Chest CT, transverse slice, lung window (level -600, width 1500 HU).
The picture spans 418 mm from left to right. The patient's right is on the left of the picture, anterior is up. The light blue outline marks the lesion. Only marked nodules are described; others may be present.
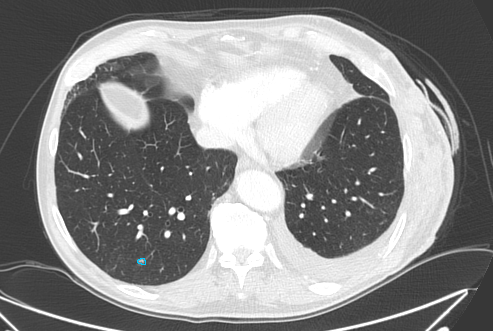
{"findings": "There is a nodule in the right lower zone, posterior, away from the chest wall, measuring about 0.6 x 0.4 cm.", "impression": "Right lower lung: nodule, mean diameter 0.5 cm."}